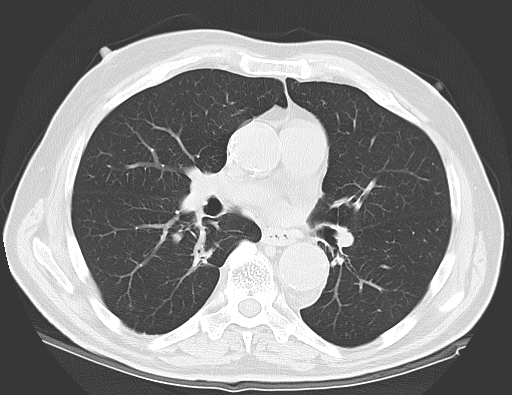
CT of the lungs, series of seven axial images, cranial to caudal, lung window (level -600, width 1500 HU).
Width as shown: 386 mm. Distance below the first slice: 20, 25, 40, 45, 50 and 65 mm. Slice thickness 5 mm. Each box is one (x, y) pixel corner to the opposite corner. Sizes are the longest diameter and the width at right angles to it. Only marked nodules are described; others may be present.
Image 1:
Nodule in the mid zone of the right lung, about 15 by 13 mm. Position: (200, 248) to (214, 264).
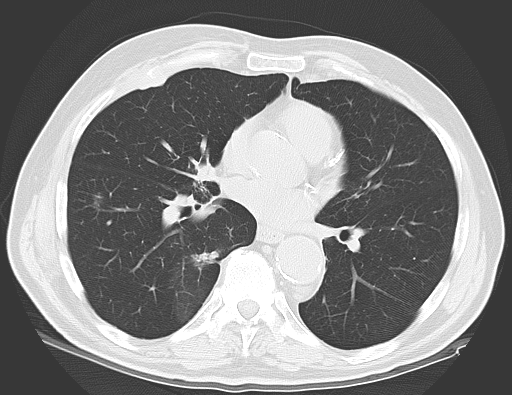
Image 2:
There are two pulmonary nodules on this slice. (1) 14 by 14 mm solid mass in the right lung, within (199, 164) to (216, 180). (2) 16 by 9 mm nodule in the right mid lung, within (199, 252) to (218, 263).
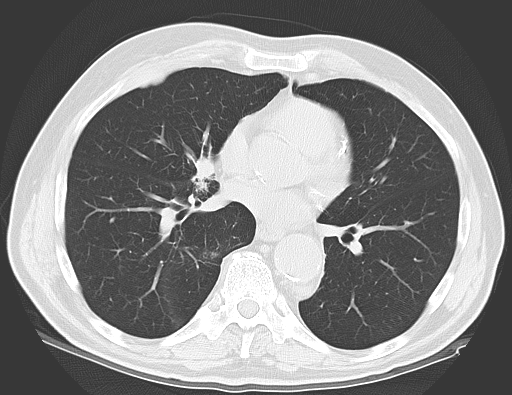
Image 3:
This slice shows a solid mass of about 19 by 16 mm in the right lung. Location on the image: (196, 155) to (215, 179).
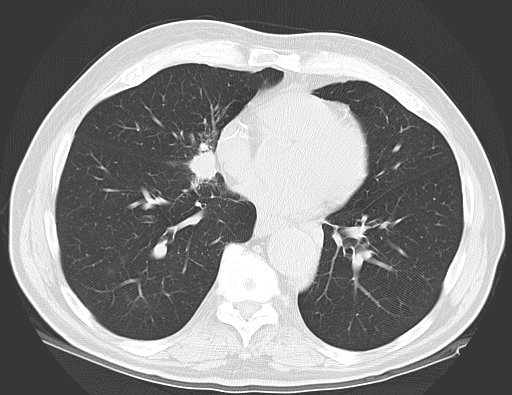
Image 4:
Solid mass in the right lung, about 34 by 22 mm. It is of uniform soft-tissue density and hides the vessels within it. Its bounding box is (190, 144) to (216, 187).
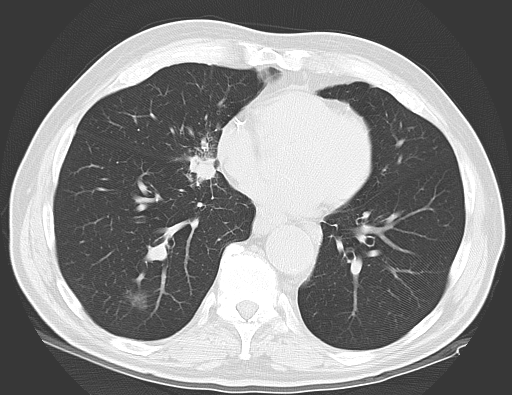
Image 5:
This slice shows a solid mass of about 23 by 22 mm in the right lung. Its bounding box is (190, 155) to (215, 184).
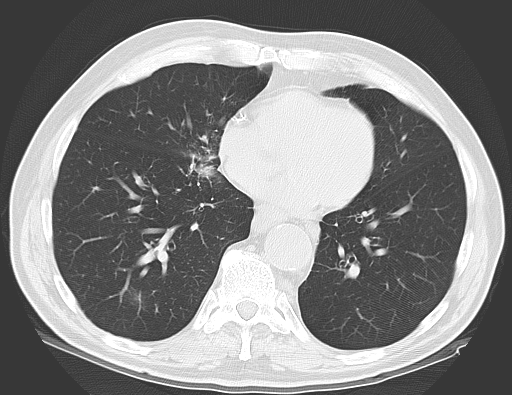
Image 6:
Solid mass in the right lung, about 14 by 10 mm. Location on the image: (199, 165) to (215, 178).
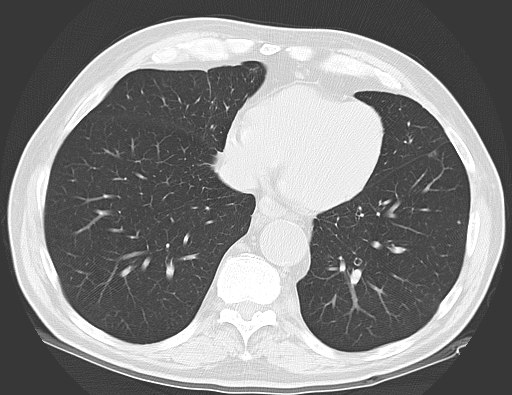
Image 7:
No nodule is recorded at this level.
Summary: These slices show two lesions in the right lung.